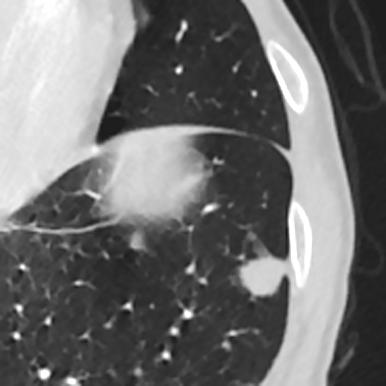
CT of the chest, enlarged axial image, lung window.
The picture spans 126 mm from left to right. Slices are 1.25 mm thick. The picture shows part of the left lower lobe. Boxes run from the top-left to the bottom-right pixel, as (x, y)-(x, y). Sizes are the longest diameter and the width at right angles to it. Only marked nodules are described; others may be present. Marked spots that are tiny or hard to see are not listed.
{"findings": "Solid nodule in the left lower lobe, about 1.6 x 1.4 cm.", "position": "Its bounding box is (240, 257)-(287, 297)."}